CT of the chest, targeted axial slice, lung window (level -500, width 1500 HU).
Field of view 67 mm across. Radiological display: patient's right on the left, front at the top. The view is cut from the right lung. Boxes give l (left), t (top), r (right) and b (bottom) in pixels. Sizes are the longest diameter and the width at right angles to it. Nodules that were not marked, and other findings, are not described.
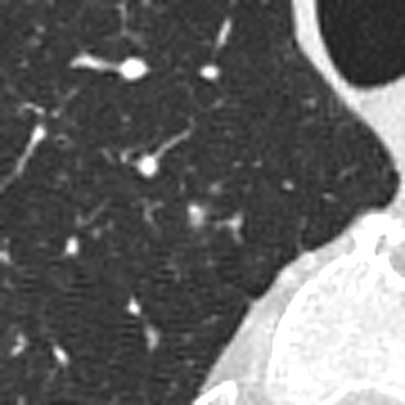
Nodule in the right lung, away from the chest wall, about 0.4 x 0.4 cm. Position: l=189, t=207, r=210, b=228.